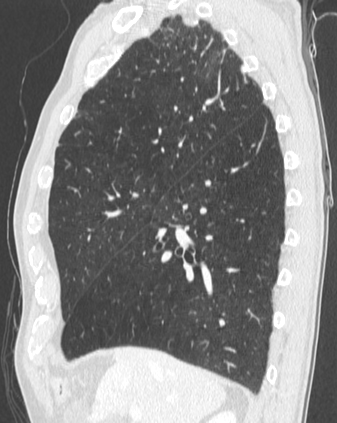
CT of the chest, sagittal reformat, lung window.
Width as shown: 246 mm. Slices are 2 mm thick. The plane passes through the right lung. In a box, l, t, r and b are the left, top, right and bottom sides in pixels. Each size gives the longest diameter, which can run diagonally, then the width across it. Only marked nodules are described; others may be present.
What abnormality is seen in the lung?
There is an ovoid solid nodule in the right lung, posterior, measuring about 7 x 5 mm.
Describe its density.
It is dense throughout, with no ground-glass part.
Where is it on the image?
Position: l=240, t=64, r=246, b=73.